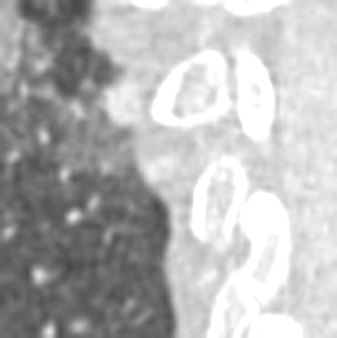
CT of the chest, targeted coronal reconstruction, lung window settings.
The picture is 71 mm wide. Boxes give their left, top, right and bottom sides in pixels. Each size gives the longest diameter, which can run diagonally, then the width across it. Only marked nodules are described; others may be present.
- Findings: Solid nodule in the lung, about 10 x 8 mm.
- Appearance: It is of uniform soft-tissue density and hides the vessels within it.
- Position: Its bounding box is left=106, top=86, right=145, bottom=123.
- Impression: Solid nodule in the lung, mean diameter 9 mm.